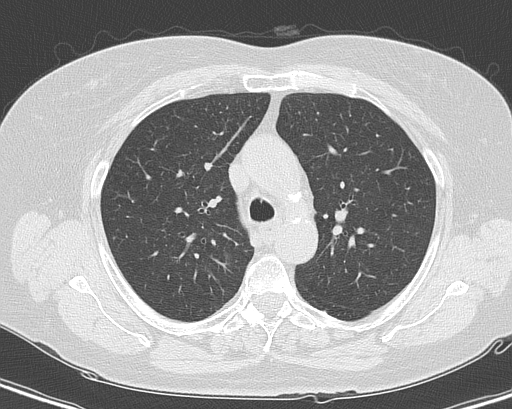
Thoracic CT, series of four axial images, cranial to caudal, lung window.
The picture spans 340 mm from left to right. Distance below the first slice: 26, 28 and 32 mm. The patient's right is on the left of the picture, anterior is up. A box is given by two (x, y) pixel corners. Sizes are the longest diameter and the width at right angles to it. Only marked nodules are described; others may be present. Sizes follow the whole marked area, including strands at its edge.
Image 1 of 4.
No nodule is recorded at this level.
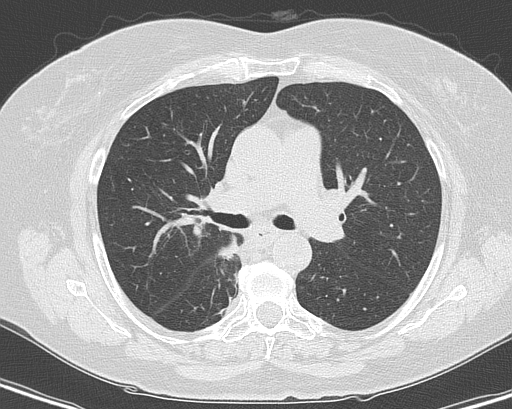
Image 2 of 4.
Solid nodule in the right mid lung, about 18 by 10 mm. Location on the image: (218, 235)-(237, 259).
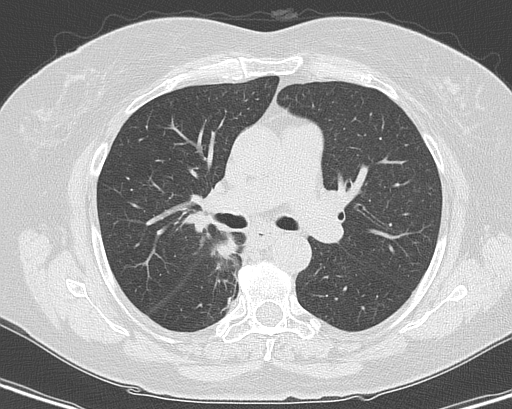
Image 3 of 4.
Irregularly shaped solid nodule in the right mid lung, against the mediastinum or hilum, about 27 by 17 mm. Its bounding box is (211, 232)-(239, 269).
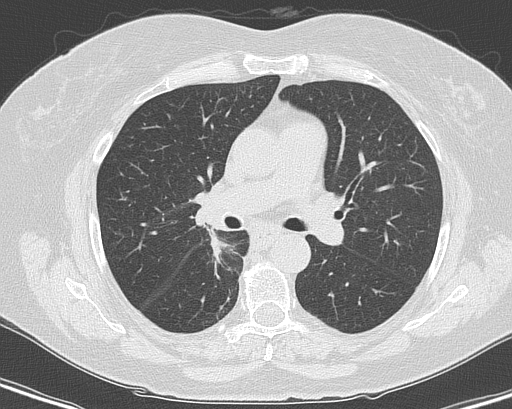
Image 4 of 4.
This slice shows a solid nodule of about 22 by 13 mm in the right mid lung. Position: (210, 231)-(230, 262).
Summary: Solid nodule in the right mid lung, up to 27 mm on these images.